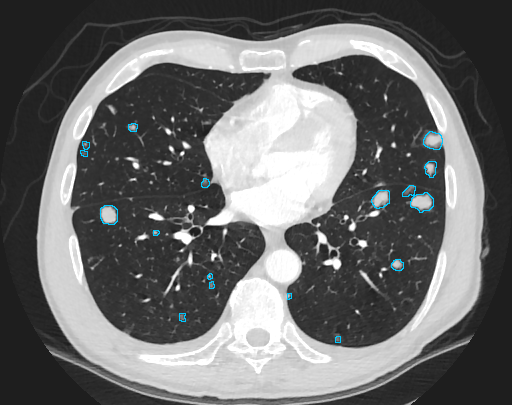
CT of the lungs, axial image at the level of the lower lung zones, lung window settings.
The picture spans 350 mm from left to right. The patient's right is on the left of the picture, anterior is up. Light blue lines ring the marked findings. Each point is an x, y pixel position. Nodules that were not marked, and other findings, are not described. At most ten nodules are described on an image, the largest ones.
Numerous pulmonary nodules are seen on this slice. (1) Lung nodule, 5 mm, in the right lower zone, at (86, 145). (2) 13 x 12 mm lung nodule in the lower zone of the right lung, surrounded by aerated lung, at (109, 214). (3) Lung nodule, 5 mm, in the right lower lung, anterior, away from the chest wall, at (132, 127). (4) 5 mm lung nodule in the lower zone of the right lung, at (205, 183). (5) Lung nodule, 14 x 10 mm, in the lower zone of the left lung, away from the chest wall, at (382, 198). (6) Lung nodule, 7 mm, in the lower zone of the left lung, away from the chest wall, at (397, 265). (7) 10 x 6 mm lung nodule in the left lower lung, at (410, 190). (8) Lung nodule, 15 x 12 mm, in the lower zone of the left lung, close to the pleura, at (423, 202). (9) Lung nodule, 10 x 7 mm, in the left lower lung, subpleural, at (430, 167). (10) 13 x 12 mm lung nodule in the left lower zone, anterior, abutting the pleura, at (432, 140).